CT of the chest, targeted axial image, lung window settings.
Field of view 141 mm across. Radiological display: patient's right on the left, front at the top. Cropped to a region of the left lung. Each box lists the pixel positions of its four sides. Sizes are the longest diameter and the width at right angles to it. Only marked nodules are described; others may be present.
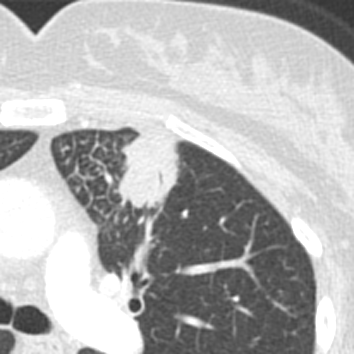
There is a solid lung mass in the left lung, measuring about 31 x 25 mm. Position: left=120, top=136, right=176, bottom=207.